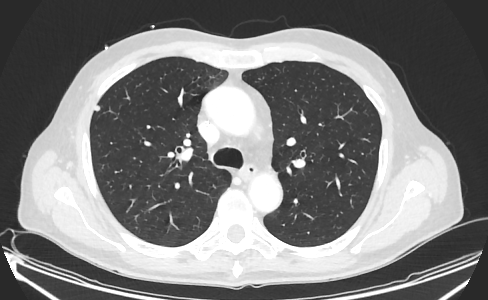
Thoracic CT, an overview slice, then enlarged views.
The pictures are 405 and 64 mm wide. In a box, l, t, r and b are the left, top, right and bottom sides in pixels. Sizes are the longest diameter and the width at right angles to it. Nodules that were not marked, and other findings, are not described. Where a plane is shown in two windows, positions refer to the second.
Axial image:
Nodule in the right upper lobe, anteriorly, against the costal pleura, about 7 x 5 mm. Location on the image: l=94, t=105, r=100, b=111.
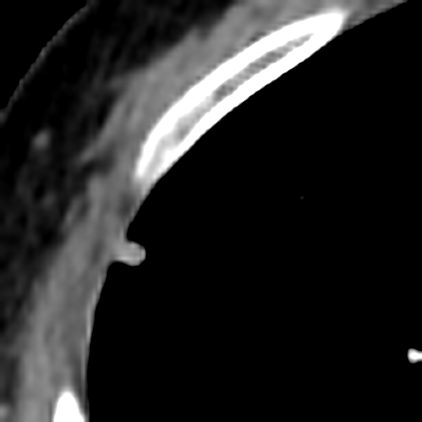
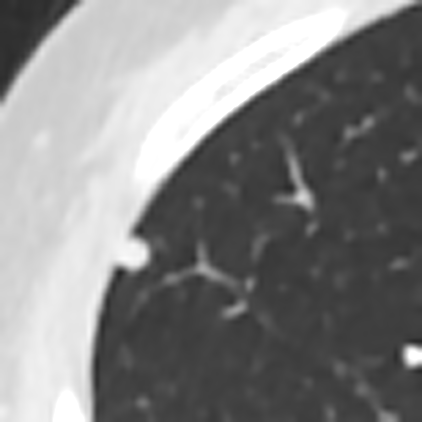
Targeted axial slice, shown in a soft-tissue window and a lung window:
Nodule in the lung, abutting the pleura, about 7 x 5 mm. Position: l=115, t=236, r=152, b=273.
Summary: Nodule in the right upper lobe. It is 7 x 5 mm at its widest and spans 6 mm craniocaudally.